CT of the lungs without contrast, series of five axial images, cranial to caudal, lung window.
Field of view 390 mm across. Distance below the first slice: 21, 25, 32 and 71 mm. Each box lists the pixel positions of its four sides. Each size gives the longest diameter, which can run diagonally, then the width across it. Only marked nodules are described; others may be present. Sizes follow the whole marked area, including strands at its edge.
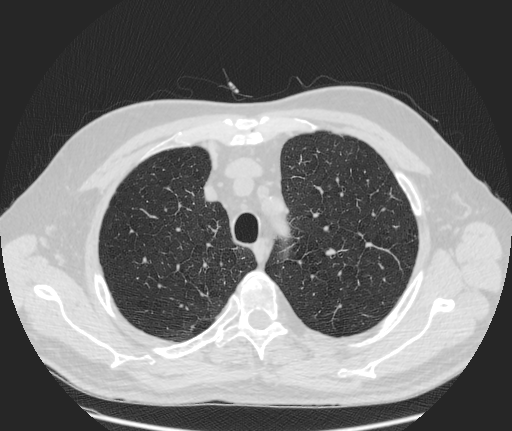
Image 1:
No nodule is recorded at this level.
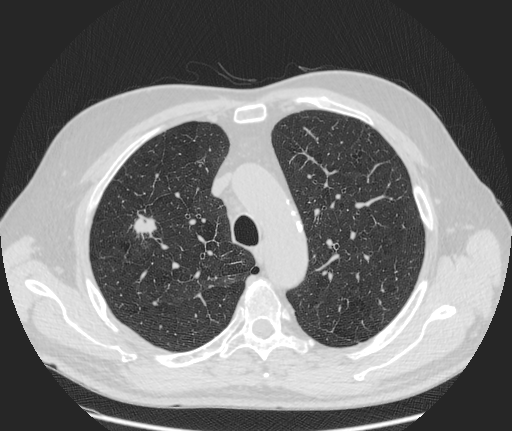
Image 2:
A solid nodule is seen in the right upper lobe; it measures about 18 by 16 mm on this slice. Location on the image: left=134, top=215, right=156, bottom=233.
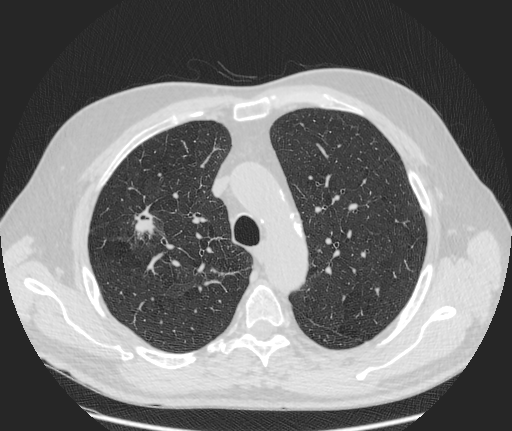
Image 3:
At this level it is about 23 by 14 mm. It lies within left=135, top=206, right=154, bottom=235.
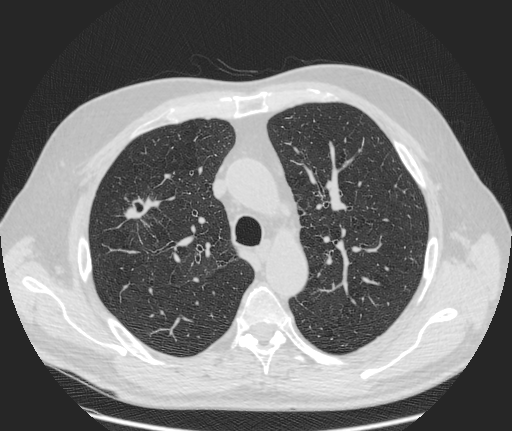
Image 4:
The nodule measures about 30 by 15 mm here. Position: left=125, top=196, right=161, bottom=221.
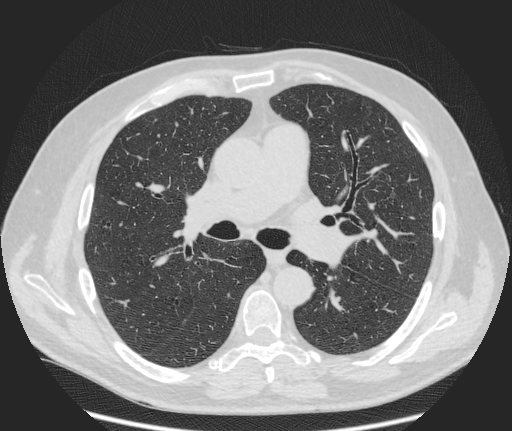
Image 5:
No nodule is recorded at this level.
Summary: Solid nodule in the right upper lobe, up to 30 mm on these images.